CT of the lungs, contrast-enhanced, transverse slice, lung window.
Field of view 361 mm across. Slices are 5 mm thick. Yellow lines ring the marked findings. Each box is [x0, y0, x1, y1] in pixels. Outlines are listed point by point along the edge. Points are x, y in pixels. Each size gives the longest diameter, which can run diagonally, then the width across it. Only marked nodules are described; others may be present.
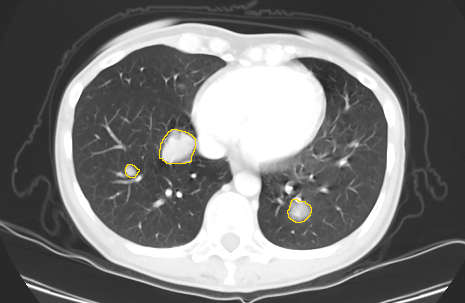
Description: Three lesions are seen on this slice. (1) Nodule, 10 by 10 mm, in the right lower zone, away from the chest wall, within [126, 165, 138, 176]. (2) Solid mass, 30 by 28 mm, in the lower zone of the right lung, outline 172,130 168,133 161,144 160,157 162,157 167,162 189,161 190,155 194,147 194,139 187,133. (3) 18 by 18 mm solid nodule in the lower zone of the left lung, posterior, surrounded by aerated lung, outline 293,200 291,203 290,209 288,211 289,216 296,221 303,220 309,214 310,208 304,202 298,202 296,200.
Conclusion: Multiple pulmonary lesions in both lungs, up to 30 mm here.